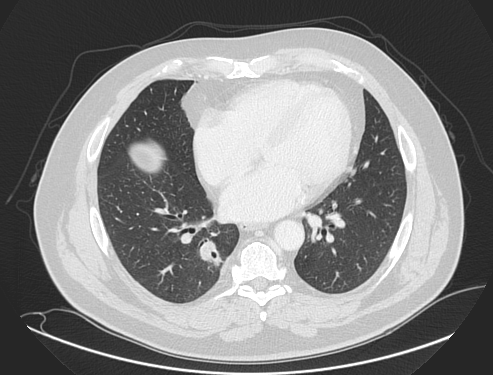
Thoracic CT with intravenous contrast, axial slice, lung window.
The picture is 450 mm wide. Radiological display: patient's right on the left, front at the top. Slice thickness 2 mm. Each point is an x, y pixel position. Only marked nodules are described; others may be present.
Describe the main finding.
Solid nodule in the right lung, posteriorly, about 26 by 18 mm.
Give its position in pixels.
Location on the image: (208, 252).